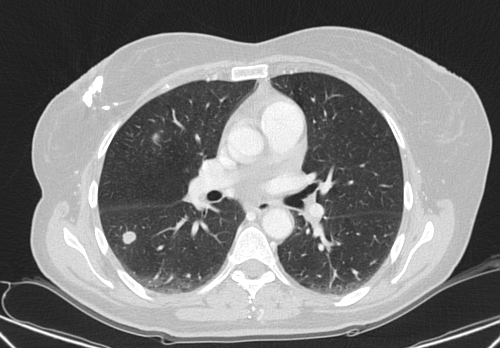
Thoracic CT with intravenous contrast, axial image, lung window settings.
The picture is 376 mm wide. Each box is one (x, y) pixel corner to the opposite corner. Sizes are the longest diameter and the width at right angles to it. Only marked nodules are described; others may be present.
Two nodules are seen on this slice. (1) 12 x 10 mm solid pulmonary nodule in the right mid zone, posteriorly, peripheral, within (122, 232) to (136, 243). (2) 6 mm solid pulmonary nodule in the right mid lung, anterior, within (152, 132) to (159, 140).